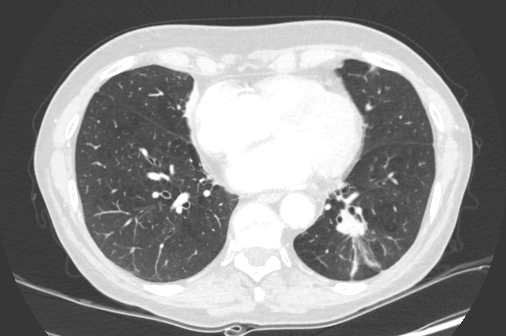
CT of the chest, axial image, lung window.
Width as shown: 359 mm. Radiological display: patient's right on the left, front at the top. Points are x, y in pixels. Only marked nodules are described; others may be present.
Solid lung nodule in the left lower lung, posterior, surrounded by aerated lung, about 23 by 16 mm. It is of uniform soft-tissue density and hides the vessels within it. Position: (350, 226).